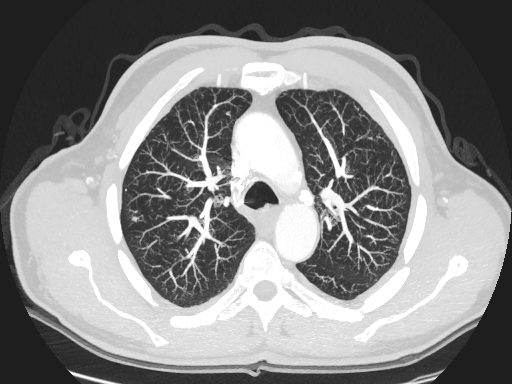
Chest CT, contrast-enhanced, axial maximum intensity projection, 11 mm slab, lung window (level -450, width 1500 HU).
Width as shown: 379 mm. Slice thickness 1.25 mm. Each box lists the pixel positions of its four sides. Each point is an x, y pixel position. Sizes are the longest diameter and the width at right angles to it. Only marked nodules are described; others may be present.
{"findings": "Two nodules are seen on this projection. (1) Nodule, 0.3 x 0.2 cm, in the right upper zone, at (126, 190). (2) Nodule, 0.6 x 0.5 cm, in the right upper lobe, within left=131, top=216, right=139, bottom=222."}